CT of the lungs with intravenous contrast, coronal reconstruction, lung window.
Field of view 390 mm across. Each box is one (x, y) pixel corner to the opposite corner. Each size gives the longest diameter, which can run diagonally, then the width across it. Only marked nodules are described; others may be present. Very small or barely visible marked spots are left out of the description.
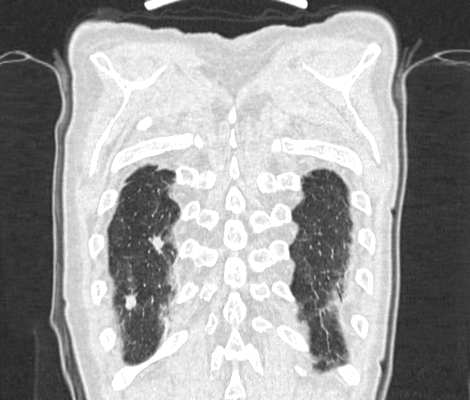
A solid lung nodule is seen in the right lower lobe; it measures about 14 by 11 mm on this plane. It is of uniform soft-tissue density and hides the vessels within it. Location on the image: (126, 294) to (136, 309).